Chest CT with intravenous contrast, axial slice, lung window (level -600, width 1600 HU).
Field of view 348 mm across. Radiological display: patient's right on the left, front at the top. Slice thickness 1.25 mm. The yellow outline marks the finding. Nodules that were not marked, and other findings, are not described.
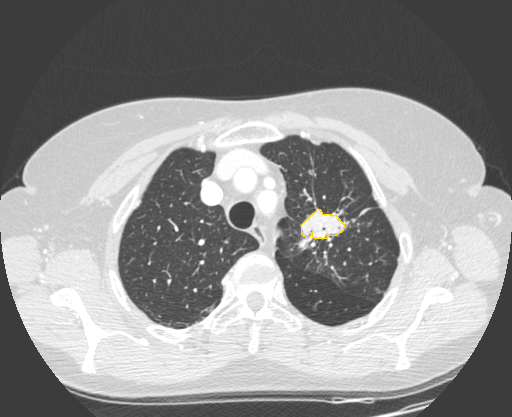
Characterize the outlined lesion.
This slice shows a solid mass of about 29 x 19 mm in the upper zone of the left lung, away from the chest wall.
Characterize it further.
It is dense throughout, with no ground-glass part.